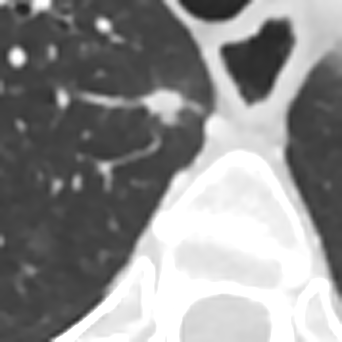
CT of the chest, targeted transverse slice, lung window (level -500, width 1500 HU).
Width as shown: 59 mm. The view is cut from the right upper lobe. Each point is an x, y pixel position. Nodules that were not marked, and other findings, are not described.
- Findings: Solid nodule in the right upper lobe, about 0.7 x 0.6 cm.
- Appearance: It is dense throughout, with no ground-glass part.
- Position: (166, 107).
- Impression: Solid nodule in the right upper lobe, mean diameter 0.7 cm.